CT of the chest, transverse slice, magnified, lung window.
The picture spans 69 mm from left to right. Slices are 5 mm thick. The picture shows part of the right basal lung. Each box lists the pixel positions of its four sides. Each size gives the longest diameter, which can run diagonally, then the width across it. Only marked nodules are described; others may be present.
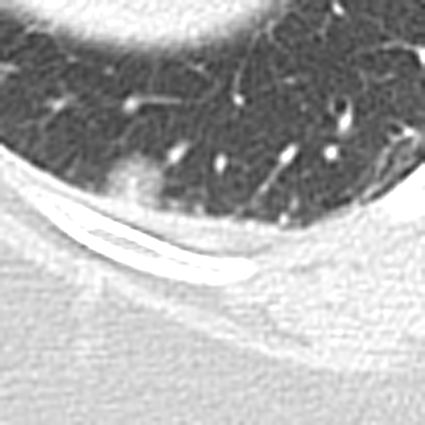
- Findings: There is a solid nodule in the right basal zone, abutting the pleura, measuring about 11 x 8 mm.
- Position: left=103, top=157, right=164, bottom=205.